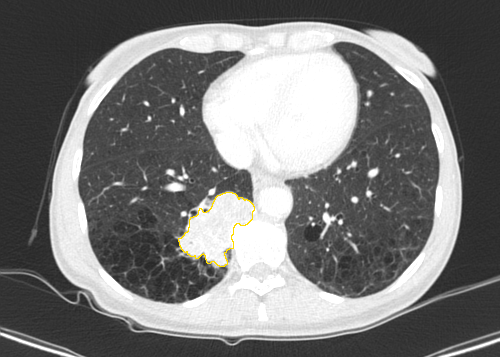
Chest CT, axial slice, lung window settings.
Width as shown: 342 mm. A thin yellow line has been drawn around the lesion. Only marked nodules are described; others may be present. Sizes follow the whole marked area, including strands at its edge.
- Findings: A solid mass is seen in the right lower lobe, posteriorly; it measures about 56 x 42 mm on this slice.